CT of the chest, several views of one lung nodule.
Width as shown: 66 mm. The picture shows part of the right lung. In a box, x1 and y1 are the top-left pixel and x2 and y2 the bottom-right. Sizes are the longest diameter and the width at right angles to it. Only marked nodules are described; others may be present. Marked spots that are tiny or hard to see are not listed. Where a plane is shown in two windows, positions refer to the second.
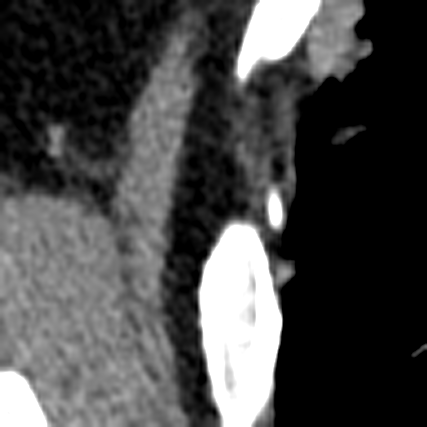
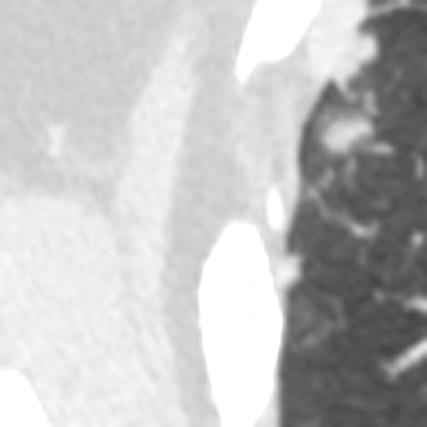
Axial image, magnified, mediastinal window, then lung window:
Lung nodule in the right lung, against the costal pleura, about 6 x 4 mm. It lies within x1=280 y1=254 x2=306 y2=288.
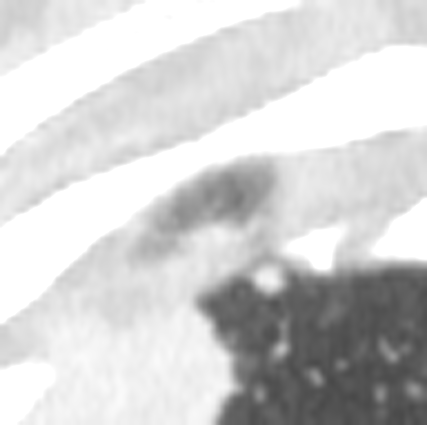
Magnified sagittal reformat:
This plane shows a lung nodule of about 5 mm in the right lung. Location on the image: x1=255 y1=273 x2=282 y2=296.
IMPRESSION: Lung nodule in the right lung. It has a volume of about 48 mm³ and a craniocaudal extent of 4 mm.